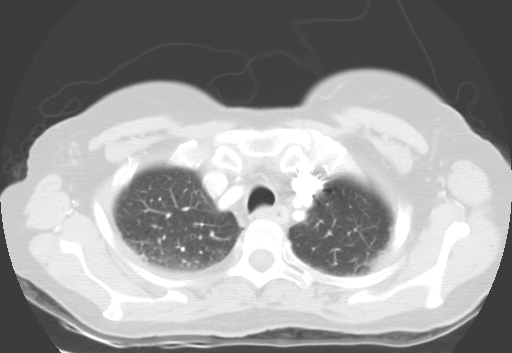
Chest CT, five axial slices from top to bottom, lung window (level -600, width 1600 HU).
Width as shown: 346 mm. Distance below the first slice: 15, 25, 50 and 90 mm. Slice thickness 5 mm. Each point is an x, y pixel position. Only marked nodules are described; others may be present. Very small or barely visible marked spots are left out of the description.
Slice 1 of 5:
No nodule is marked on this slice.
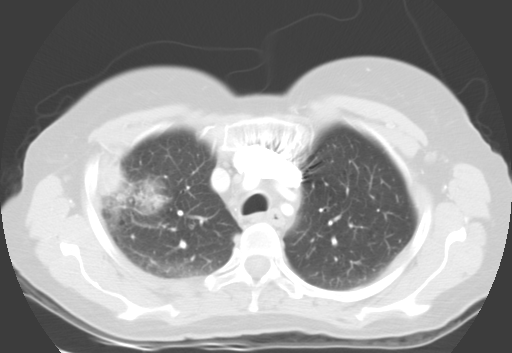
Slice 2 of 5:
This slice shows a solid mass of about 48 by 36 mm in the right upper lobe. Position: (142, 196).
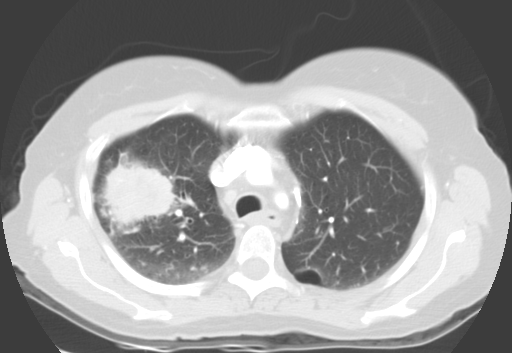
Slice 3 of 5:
This slice shows a solid mass of about 53 by 47 mm in the right upper lobe. It lies at (134, 192).
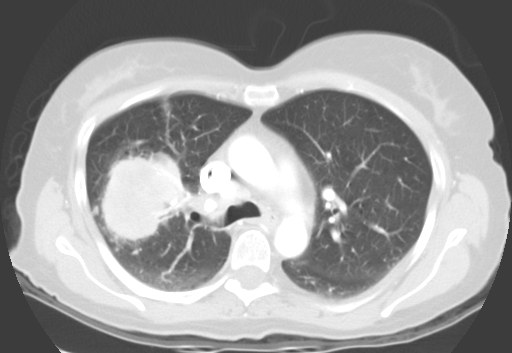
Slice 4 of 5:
At least two lesions are seen on this slice. (1) Solid nodule, 8 by 4 mm, in the right lung, at (96, 212). (2) Solid mass, 66 by 52 mm, in the right upper lobe, at (134, 200).
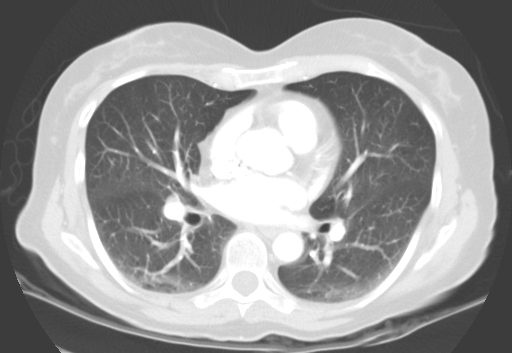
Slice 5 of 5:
No nodule is recorded at this level.
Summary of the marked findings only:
These slices show multiple lesions in the right lung.